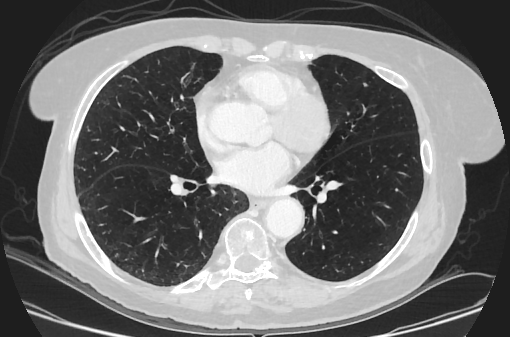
Chest CT, axial slice, lung window.
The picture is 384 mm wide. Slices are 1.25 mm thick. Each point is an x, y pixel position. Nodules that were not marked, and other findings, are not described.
Description: Nodule in the left lung, anterior, about 0.4 x 0.3 cm. This slice passes near its lower edge. Location on the image: (365, 85).